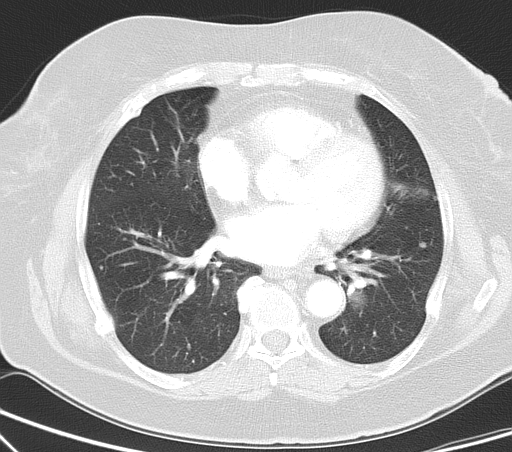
Thoracic CT, contrast-enhanced, axial slice through the lower lungs, lung window (level -550, width 1400 HU).
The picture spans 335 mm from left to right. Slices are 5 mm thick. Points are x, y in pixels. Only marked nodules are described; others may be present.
Description: Two nodules are seen on this slice. (1) 0.3 x 0.3 cm nodule in the lower zone of the right lung, subpleural, at (101, 266). (2) 0.6 x 0.4 cm nodule in the left lower lung, close to the pleura, at (422, 244).
Impression: Multiple pulmonary nodules in both lungs, up to 0.6 cm here.